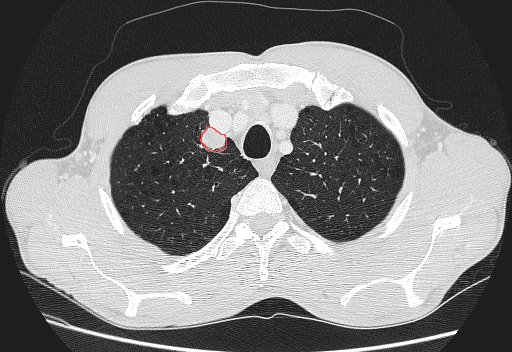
Chest CT, axial image, lung window (level -450, width 1500 HU).
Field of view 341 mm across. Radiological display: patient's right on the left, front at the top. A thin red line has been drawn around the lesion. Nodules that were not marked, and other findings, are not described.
Findings: This slice shows a solid nodule of about 17 by 14 mm in the right upper lobe, anterior.